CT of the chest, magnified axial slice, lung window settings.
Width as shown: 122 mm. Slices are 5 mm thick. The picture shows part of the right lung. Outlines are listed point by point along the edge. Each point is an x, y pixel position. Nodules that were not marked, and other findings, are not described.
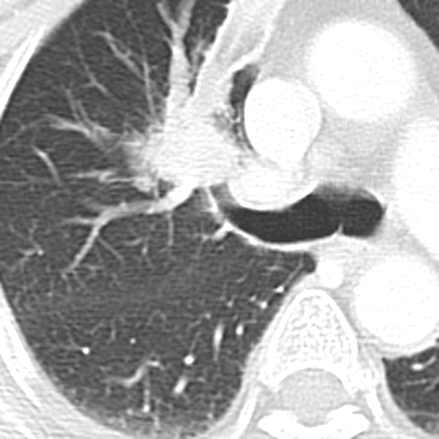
Findings: A solid lung mass is seen in the right lung; it measures about 30 x 20 mm on this slice. It is dense throughout, with no ground-glass part. Its edge follows 138,157 146,171 187,187 205,187 232,178 244,165 235,143 221,129 193,114 188,114 165,137 151,140 142,147.